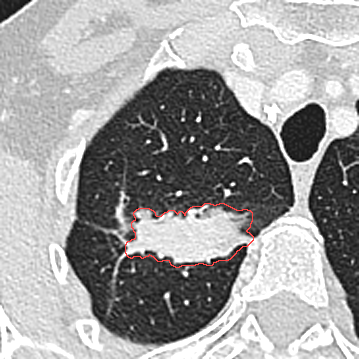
Thoracic CT, axial slice, magnified, lung window settings.
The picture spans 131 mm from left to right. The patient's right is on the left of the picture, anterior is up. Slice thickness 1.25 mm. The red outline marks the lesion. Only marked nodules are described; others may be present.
Description: A solid mass is seen in the lung; it measures about 47 by 26 mm on this slice.
IMPRESSION: Solid mass in the lung, 47 mm.